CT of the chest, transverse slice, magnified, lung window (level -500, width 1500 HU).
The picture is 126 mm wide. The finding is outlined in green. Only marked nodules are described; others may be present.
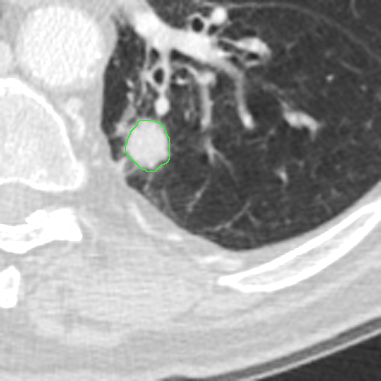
A solid nodule is seen in the lung; it measures about 16 by 14 mm on this slice.